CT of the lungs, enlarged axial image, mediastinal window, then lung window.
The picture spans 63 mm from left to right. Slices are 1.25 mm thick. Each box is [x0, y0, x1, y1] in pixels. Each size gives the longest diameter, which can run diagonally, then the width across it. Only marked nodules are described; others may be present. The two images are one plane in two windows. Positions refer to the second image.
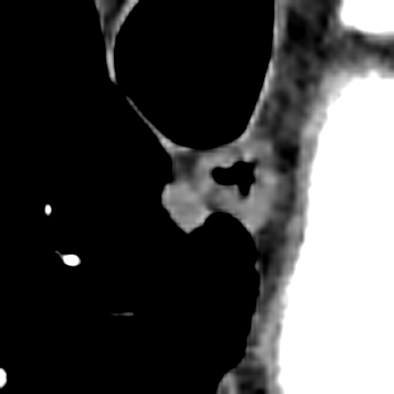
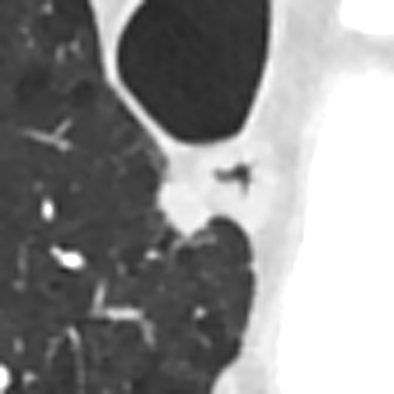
{"findings": "A solid pulmonary nodule is seen; it measures about 10 x 8 mm on this slice.", "position": "[160, 179, 213, 238].", "impression": "Solid pulmonary nodule in the lung, 9 mm in average diameter."}